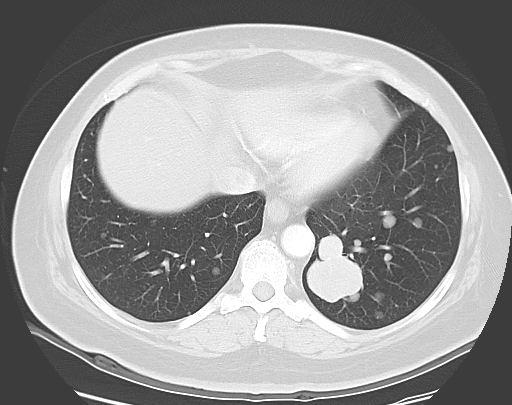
CT of the chest, an overview slice, then enlarged views.
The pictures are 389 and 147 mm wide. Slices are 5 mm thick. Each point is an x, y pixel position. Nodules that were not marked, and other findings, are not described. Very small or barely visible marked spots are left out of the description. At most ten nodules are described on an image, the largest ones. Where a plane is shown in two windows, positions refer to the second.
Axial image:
This slice shows 12 pulmonary lesions. (1) 6 mm nodule in the right lower zone, away from the chest wall, at (104, 236). (2) Nodule, 9 x 7 mm, in the right lower zone, posterior, at (216, 272). (3) Solid mass, 55 x 44 mm, in the left lower lobe, posterior, at (334, 278). (4) Nodule, 7 mm, in the lower zone of the left lung, surrounded by aerated lung, at (357, 242). (5) 6 mm nodule in the lower zone of the left lung, posterior, at (378, 315). (6) 6 mm nodule in the left lower lung, posterior, at (378, 297). (7) 12 x 10 mm nodule in the left lower zone, surrounded by aerated lung, at (390, 222). (8) 7 x 5 mm nodule in the left lower lung, away from the chest wall, at (388, 257). (9) 8 mm nodule in the lower zone of the left lung, away from the chest wall, at (417, 222). (10) Nodule, 6 mm, in the lower zone of the left lung, anterior, in contact with the chest wall pleura, at (450, 149).
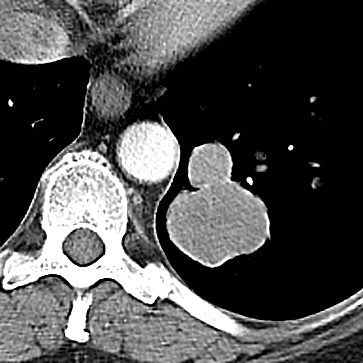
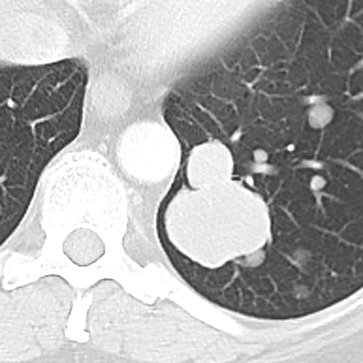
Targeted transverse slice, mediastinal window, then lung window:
At least six lesions are seen on this slice. (1) Solid mass, 55 x 44 mm, at (217, 222). (2) 7 mm nodule, away from the chest wall, at (261, 155). (3) Nodule, 6 mm, at (300, 292). (4) 6 mm nodule, at (300, 258). (5) 7 x 5 mm nodule, away from the chest wall, at (317, 184). (6) 12 x 10 mm nodule, surrounded by aerated lung, at (323, 116).
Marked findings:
These slices show multiple lesions in both lungs.